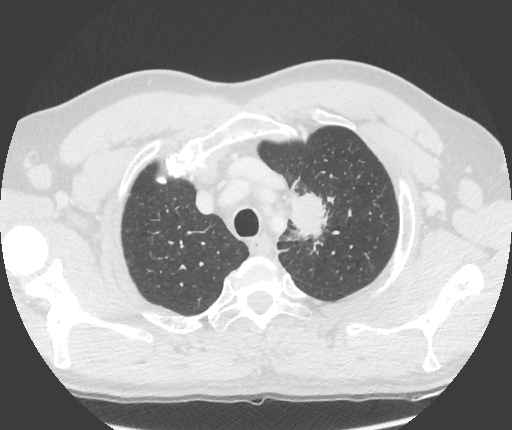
CT of the chest, axial slice, lung window settings.
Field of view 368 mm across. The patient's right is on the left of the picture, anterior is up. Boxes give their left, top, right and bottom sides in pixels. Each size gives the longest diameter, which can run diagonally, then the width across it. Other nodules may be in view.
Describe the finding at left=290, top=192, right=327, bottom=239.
Solid lung mass in the left upper zone, about 36 by 31 mm.